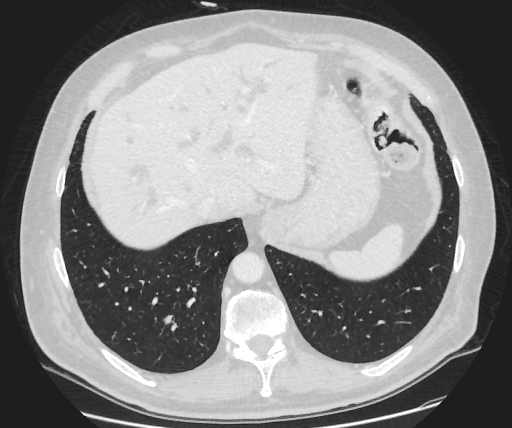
Thoracic CT with intravenous contrast, axial slice, lung window settings.
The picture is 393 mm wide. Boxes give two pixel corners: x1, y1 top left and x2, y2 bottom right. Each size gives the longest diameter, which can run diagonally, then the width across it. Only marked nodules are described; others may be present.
Solid lung nodule in the right lower lobe, posterior, about 10 by 6 mm. It lies within x1=164 y1=315 x2=173 y2=325.